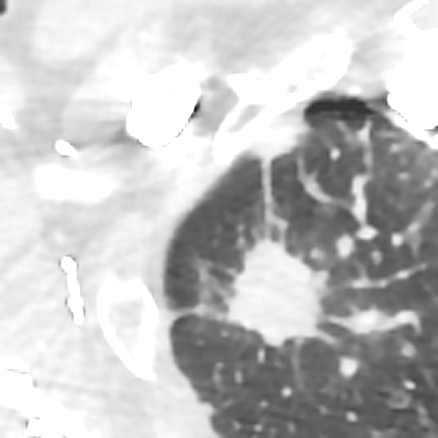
CT of the lungs, three magnified axial slices from top to bottom, lung window (level -600, width 1500 HU).
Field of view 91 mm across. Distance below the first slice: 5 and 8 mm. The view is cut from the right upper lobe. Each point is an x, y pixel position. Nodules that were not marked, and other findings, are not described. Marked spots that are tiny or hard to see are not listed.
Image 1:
There are two pulmonary nodules on this slice. (1) Solid pulmonary nodule, 2.1 x 2.0 cm, in the right lung, at (274, 292). (2) Solid pulmonary nodule, 1.4 x 0.7 cm, in the right upper lobe, at (277, 142).
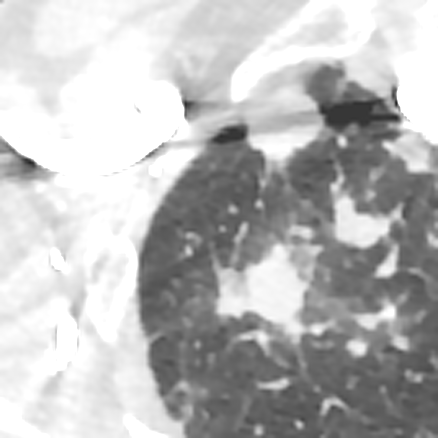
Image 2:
Three nodules are seen on this slice. (1) 1.8 x 1.5 cm solid pulmonary nodule in the right lung, at (273, 291). (2) Solid pulmonary nodule, 1.6 x 1.5 cm, in the right upper lobe, in contact with the chest wall pleura, at (279, 129). (3) 1.1 x 0.7 cm pulmonary nodule in the right lung, against the mediastinum or hilum, at (411, 150).
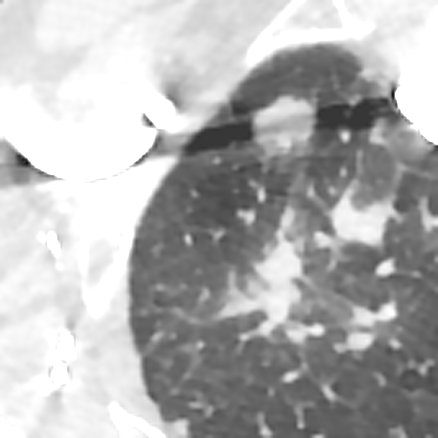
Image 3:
At least two nodules are seen on this slice. (1) Solid pulmonary nodule, 1.8 x 1.1 cm, in the right lung, at (272, 288). (2) Solid pulmonary nodule, 1.3 x 1.2 cm, in the right upper lobe, at (281, 128).
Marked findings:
Multiple pulmonary nodules in the right lung.